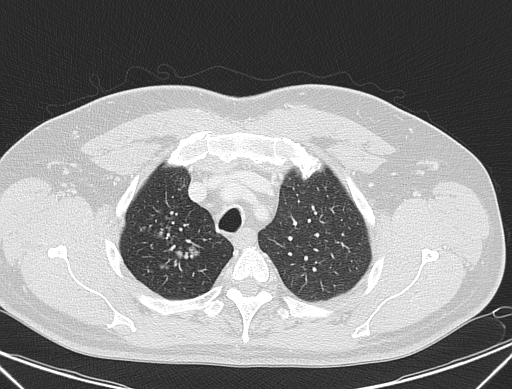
Thoracic CT, axial slice at the level of the upper lung zones, lung window.
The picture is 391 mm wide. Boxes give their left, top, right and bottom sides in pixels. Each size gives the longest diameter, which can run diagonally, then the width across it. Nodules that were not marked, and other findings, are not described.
{"findings": "There are two pulmonary nodules on this slice. (1) Subsolid lesion, 0.8 x 0.6 cm, in the right upper lobe, surrounded by aerated lung, within left=176, top=251, right=184, bottom=259. (2) 1.0 x 0.6 cm subsolid lesion in the right upper lobe, away from the chest wall, within left=188, top=247, right=199, bottom=256."}